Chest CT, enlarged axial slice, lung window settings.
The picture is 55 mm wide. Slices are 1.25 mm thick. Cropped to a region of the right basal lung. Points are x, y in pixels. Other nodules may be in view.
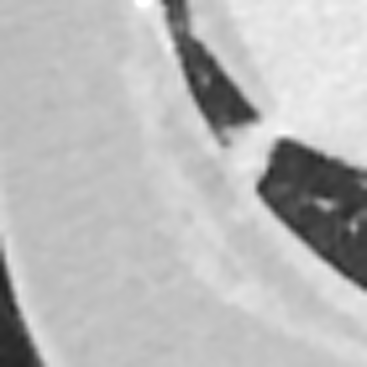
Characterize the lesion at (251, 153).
Solid lung nodule in the right basal zone, about 10 x 7 mm.